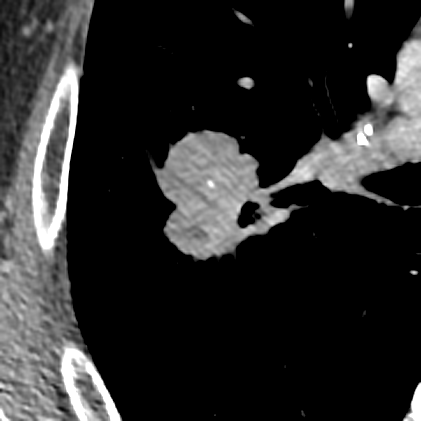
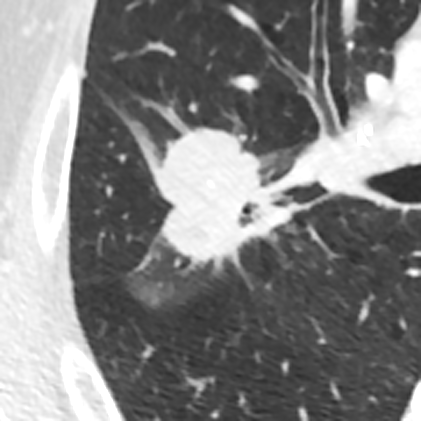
Chest CT, axial slice, magnified, shown in a soft-tissue window and a lung window.
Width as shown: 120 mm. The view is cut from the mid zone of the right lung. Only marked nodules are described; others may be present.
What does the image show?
Solid lung mass in the right mid lung, about 4.3 x 3.7 cm.